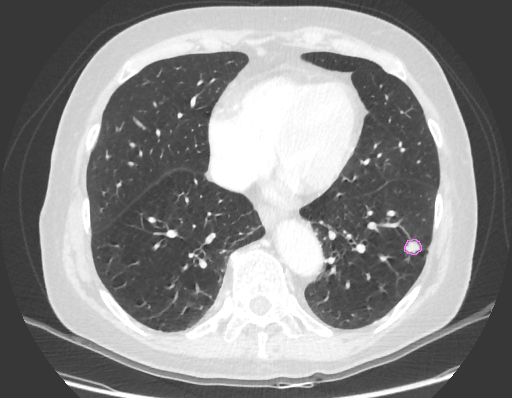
CT of the chest, contrast-enhanced, axial image at the level of the lower lung zones, lung window settings.
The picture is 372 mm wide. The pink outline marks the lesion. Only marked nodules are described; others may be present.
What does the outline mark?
This slice shows a solid pulmonary nodule of about 12 by 10 mm in the left lower lobe, close to the pleura.
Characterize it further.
It is dense throughout, with no ground-glass part.